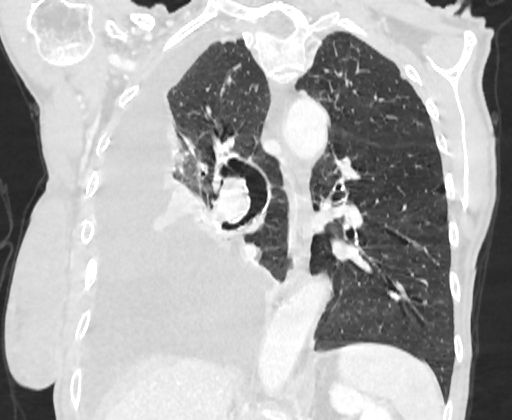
CT of the chest with intravenous contrast, coronal reformatted image, lung window settings.
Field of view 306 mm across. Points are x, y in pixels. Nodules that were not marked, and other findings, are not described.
A pulmonary nodule is seen in the left apical zone; it measures about 4 mm on this plane. It lies at (325, 70).